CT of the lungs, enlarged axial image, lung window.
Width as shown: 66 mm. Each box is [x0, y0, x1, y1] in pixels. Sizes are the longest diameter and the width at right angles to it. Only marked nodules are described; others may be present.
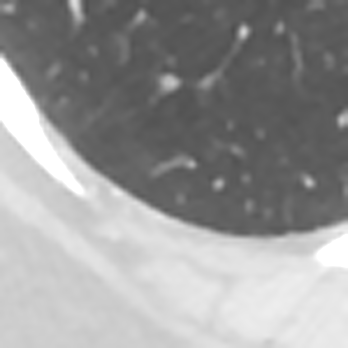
Description: There is a nodule in the lung, measuring about 4 mm. It lies within [158, 79, 180, 96].